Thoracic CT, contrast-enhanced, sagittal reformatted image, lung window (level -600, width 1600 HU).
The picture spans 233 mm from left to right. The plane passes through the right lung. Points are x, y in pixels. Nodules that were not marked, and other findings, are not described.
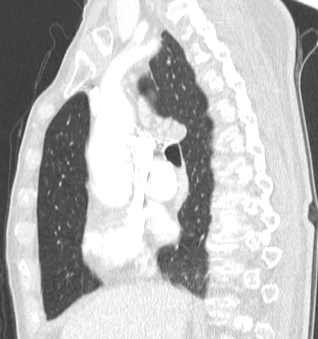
FINDINGS: A nodule is seen in the apical zone of the right lung; it measures about 0.5 x 0.3 cm on this plane. It lies at (169, 60).
IMPRESSION: Right apical zone: nodule, 0.4 cm in average diameter.